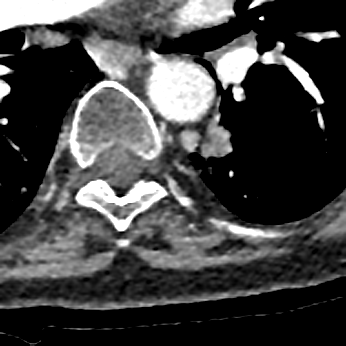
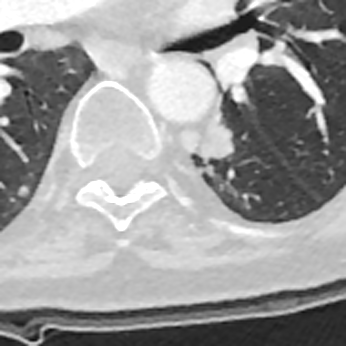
Chest CT, one nodule in several planes.
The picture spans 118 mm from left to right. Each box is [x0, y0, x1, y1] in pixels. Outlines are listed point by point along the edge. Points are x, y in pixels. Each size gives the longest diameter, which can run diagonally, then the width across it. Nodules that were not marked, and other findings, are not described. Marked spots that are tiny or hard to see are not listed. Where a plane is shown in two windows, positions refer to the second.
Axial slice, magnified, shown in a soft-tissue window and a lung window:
This slice shows at least two nodules. (1) 0.5 x 0.4 cm nodule, abutting the mediastinal or hilar structures, within [19, 186, 30, 199]. (2) 1.8 x 1.2 cm solid nodule, against the mediastinum or hilum, outline 220,113 211,120 200,147 200,156 204,164 209,161 224,161 236,152 234,132 226,126.
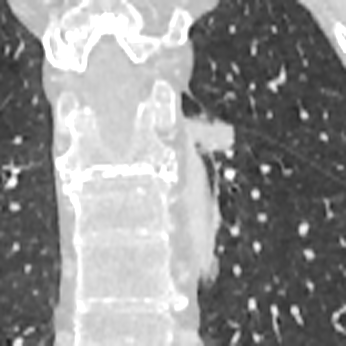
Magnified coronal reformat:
This plane shows a solid nodule of about 1.7 x 1.1 cm in the lung. Its outline runs through 192,119 196,126 196,136 203,146 234,145 235,132 230,125 210,125 206,118.
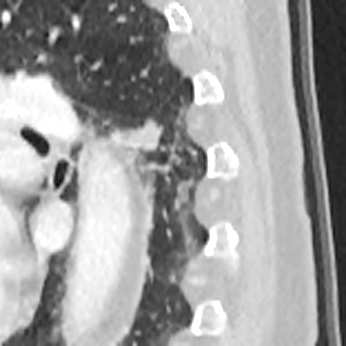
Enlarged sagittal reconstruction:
Solid nodule in the lung, about 1.4 x 0.8 cm. Outline: 164,130 159,125 146,125 141,129 134,129 125,141 132,146 158,146.
Conclusion: Multiple pulmonary nodules.